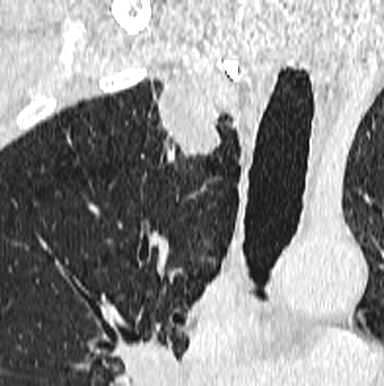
Thoracic CT, enlarged coronal reconstruction, lung window settings.
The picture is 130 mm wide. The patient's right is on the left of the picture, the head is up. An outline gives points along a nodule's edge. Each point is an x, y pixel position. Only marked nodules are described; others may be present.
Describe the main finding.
There is a solid nodule in the lung, measuring about 2.7 x 1.9 cm.
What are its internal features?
It is of uniform soft-tissue density and hides the vessels within it.
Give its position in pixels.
Outline: 164,88 157,97 158,116 183,153 196,157 215,150 220,145 220,133 214,124 219,111 204,101 202,92.